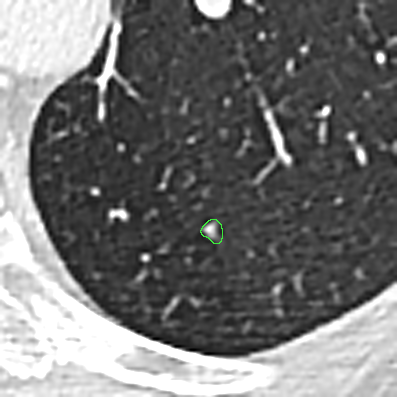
Chest CT, transverse slice, magnified, lung window (level -500, width 1500 HU).
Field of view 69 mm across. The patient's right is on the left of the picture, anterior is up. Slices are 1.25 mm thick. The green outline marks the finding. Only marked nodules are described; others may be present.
On this image: A nodule is seen in the lung, surrounded by aerated lung; it measures about 0.4 x 0.3 cm on this slice.
Impression: Nodule in the lung, 0.4 cm.